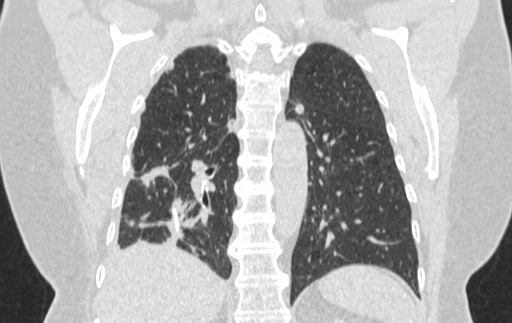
Chest CT, coronal reformatted image, lung window (level -500, width 1500 HU).
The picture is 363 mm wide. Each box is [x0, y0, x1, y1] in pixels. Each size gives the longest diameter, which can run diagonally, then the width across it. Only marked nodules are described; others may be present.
This plane shows a solid lung nodule of about 0.7 x 0.6 cm in the left upper lung. It is dense throughout, with no ground-glass part. Position: [296, 104, 304, 113].